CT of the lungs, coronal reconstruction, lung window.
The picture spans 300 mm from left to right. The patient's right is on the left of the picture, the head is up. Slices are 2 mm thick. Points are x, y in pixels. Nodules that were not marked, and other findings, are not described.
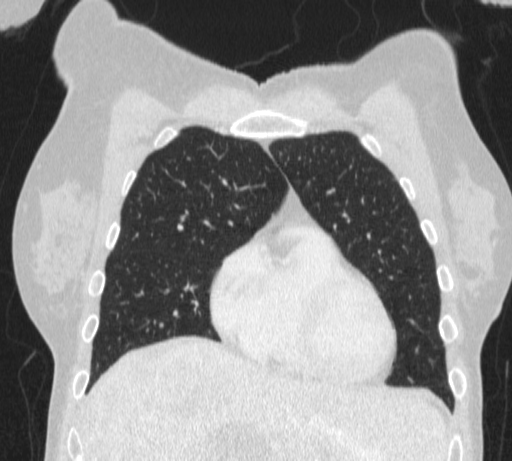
FINDINGS: This plane shows a nodule of about 0.4 x 0.3 cm in the right lower zone. Location on the image: (161, 324).
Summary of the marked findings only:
Right lower lung: nodule, 0.4 cm.